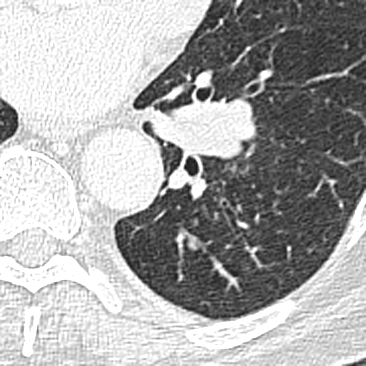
Thoracic CT, seven enlarged axial slices from top to bottom, lung window.
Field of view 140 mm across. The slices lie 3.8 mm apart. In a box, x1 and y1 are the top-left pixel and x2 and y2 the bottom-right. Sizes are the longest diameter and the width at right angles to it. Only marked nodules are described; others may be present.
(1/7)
Solid mass in the lung, about 3.1 x 2.2 cm. It is of uniform soft-tissue density and hides the vessels within it. Location on the image: x1=174 y1=103 x2=254 y2=159.
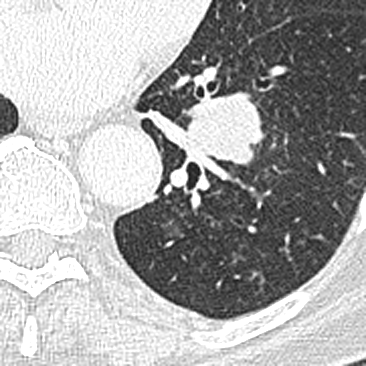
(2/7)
It measures about 2.8 x 2.4 cm on this slice. Position: x1=190 y1=97 x2=262 y2=161.
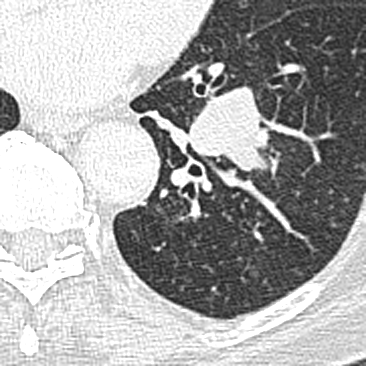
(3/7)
The mass measures about 3.2 x 2.8 cm here. Its bounding box is x1=190 y1=87 x2=260 y2=167.
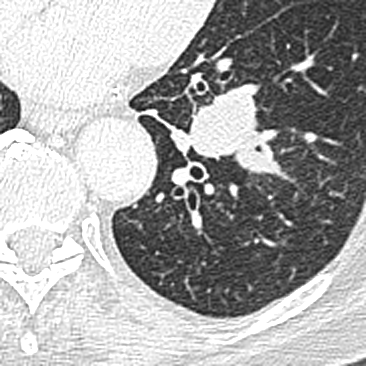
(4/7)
It measures about 3.0 x 2.3 cm on this slice. Its bounding box is x1=192 y1=93 x2=256 y2=159.
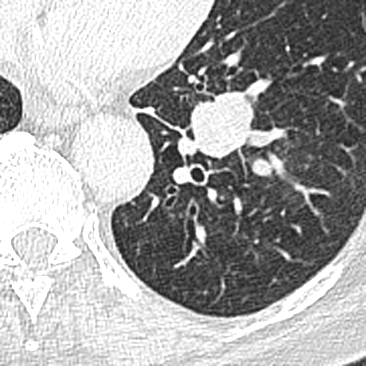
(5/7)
At this level it is about 2.8 x 2.3 cm. Its bounding box is x1=192 y1=93 x2=256 y2=159.
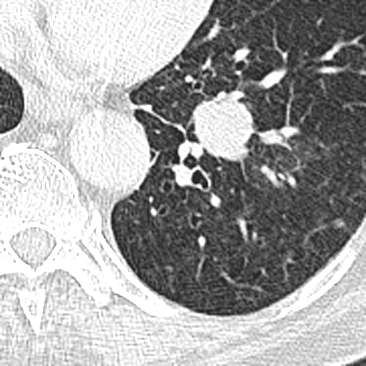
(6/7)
The mass measures about 2.7 x 2.3 cm here. Location on the image: x1=192 y1=101 x2=252 y2=157.
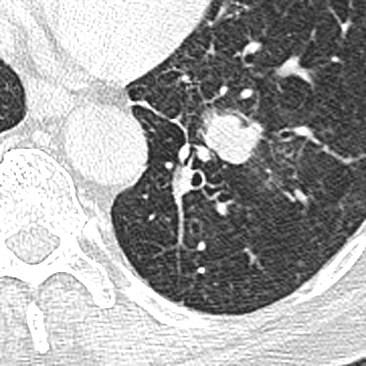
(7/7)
It measures about 2.2 x 1.8 cm on this slice. Its bounding box is x1=206 y1=117 x2=262 y2=163.
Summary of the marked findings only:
Solid mass in the lung, up to 3.2 cm on these images.